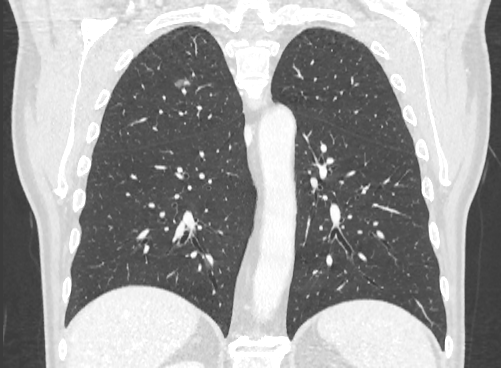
CT of the chest, contrast-enhanced, coronal reconstruction, lung window.
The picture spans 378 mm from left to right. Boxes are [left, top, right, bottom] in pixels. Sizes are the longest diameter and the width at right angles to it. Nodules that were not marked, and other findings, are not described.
{"findings": "This plane shows a part-solid nodule of about 1.1 x 0.6 cm in the right upper lung.", "position": "[176, 80, 190, 87]."}